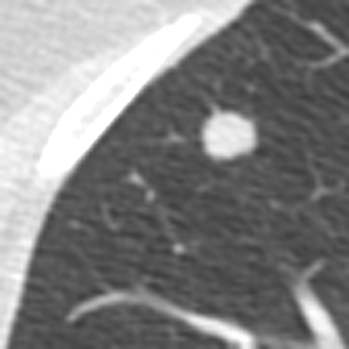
Thoracic CT, magnified transverse slice, lung window settings.
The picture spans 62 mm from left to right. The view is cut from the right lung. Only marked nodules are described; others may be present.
On this image: Solid pulmonary nodule in the right lung, about 10 by 9 mm.